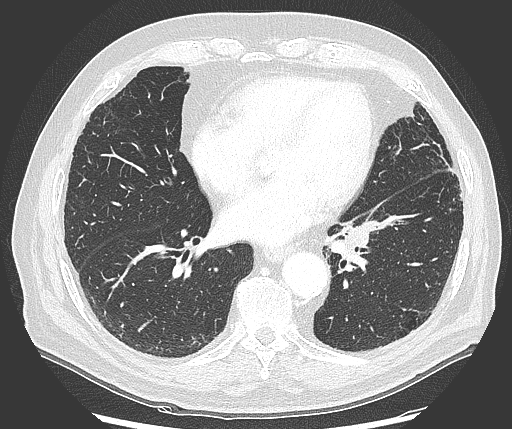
Thoracic CT, contrast-enhanced, axial image, lung window.
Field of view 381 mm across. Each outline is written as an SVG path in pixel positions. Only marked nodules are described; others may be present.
A solid mass is seen in the left lung; it measures about 2.9 x 1.5 cm on this slice. Its edge follows M377 223L375 222L365 223L350 231L345 237L346 245L350 249L357 245H364L366 243L368 233L374 229Z.